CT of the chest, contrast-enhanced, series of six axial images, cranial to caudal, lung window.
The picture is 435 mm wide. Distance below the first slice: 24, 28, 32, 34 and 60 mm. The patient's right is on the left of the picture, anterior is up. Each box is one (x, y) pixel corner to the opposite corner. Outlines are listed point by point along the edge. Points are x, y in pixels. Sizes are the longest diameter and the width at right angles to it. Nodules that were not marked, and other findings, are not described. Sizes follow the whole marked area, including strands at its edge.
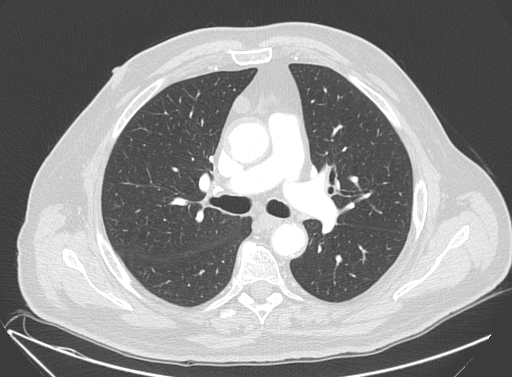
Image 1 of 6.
No nodule is marked on this slice.
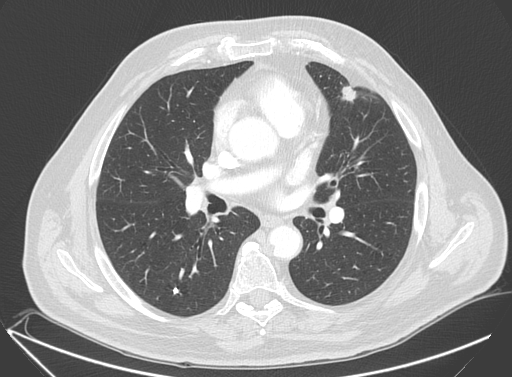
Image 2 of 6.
This slice shows a solid nodule of about 1.2 x 0.9 cm in the left mid lung, anteriorly. Position: (343, 87) to (354, 100).
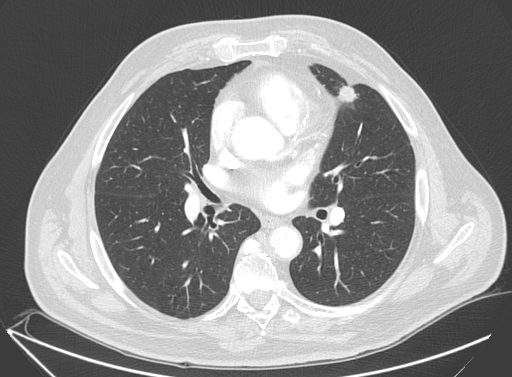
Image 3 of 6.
The nodule measures about 1.4 x 1.3 cm here. It is largest on this slice. It is of uniform soft-tissue density and hides the vessels within it. Its outline runs through 344,86 340,91 339,97 342,100 344,99 351,100 355,95 351,88.
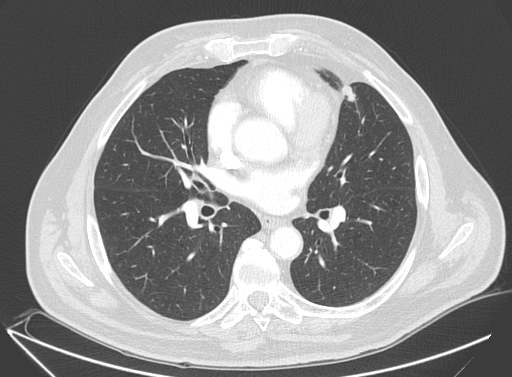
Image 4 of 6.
The nodule measures about 1.5 x 0.8 cm here. Location on the image: (342, 85) to (354, 100).
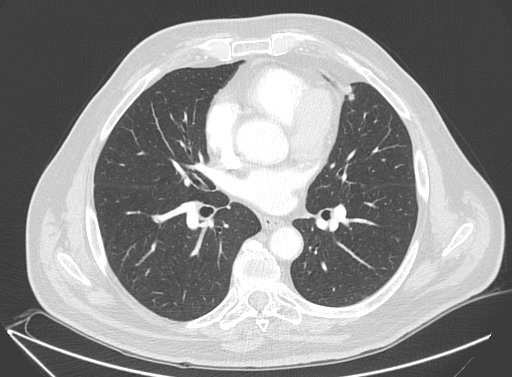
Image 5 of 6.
It measures about 1.4 x 0.7 cm on this slice. It lies within (337, 81) to (350, 93).
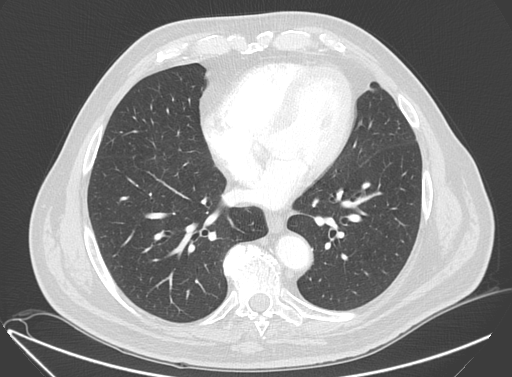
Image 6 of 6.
No nodule is recorded at this level.
Conclusion: Solid nodule in the mid zone of the left lung. It is 1.4 x 1.3 cm at its widest and spans 14 mm craniocaudally.